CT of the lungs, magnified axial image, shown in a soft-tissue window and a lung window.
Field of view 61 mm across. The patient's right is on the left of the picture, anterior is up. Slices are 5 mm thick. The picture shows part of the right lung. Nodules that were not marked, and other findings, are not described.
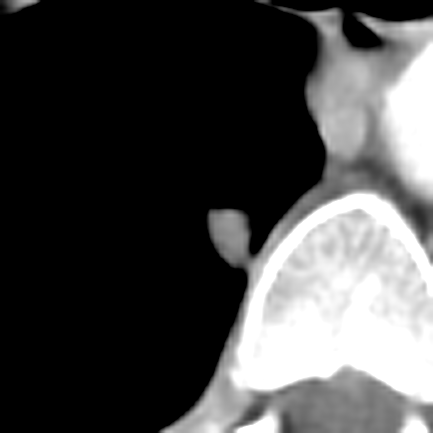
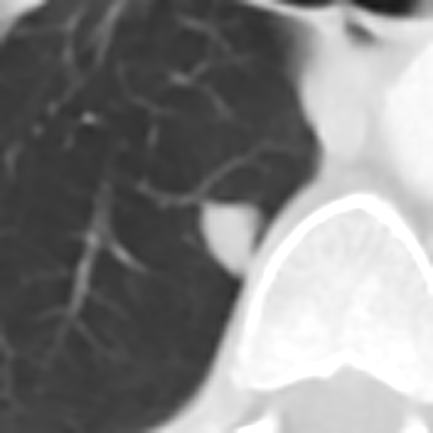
Findings: There is an oval solid nodule in the right lung, measuring about 12 x 9 mm. It is of uniform soft-tissue density and hides the vessels within it.
Conclusion: Right lung: solid nodule, 12 mm.